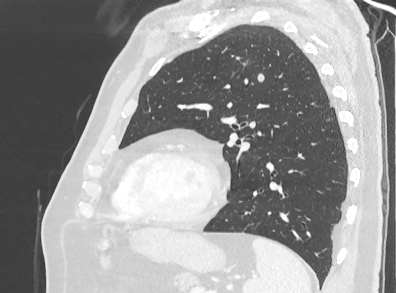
Chest CT, sagittal reformatted image, lung window.
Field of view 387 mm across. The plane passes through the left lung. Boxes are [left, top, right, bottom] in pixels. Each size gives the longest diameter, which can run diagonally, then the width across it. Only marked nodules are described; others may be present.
FINDINGS: This plane shows a solid pulmonary nodule of about 0.9 x 0.6 cm in the left upper lobe. It is of uniform soft-tissue density and hides the vessels within it. Position: [258, 73, 264, 81].
Conclusion: Solid pulmonary nodule in the left upper lobe, 0.8 cm in average diameter.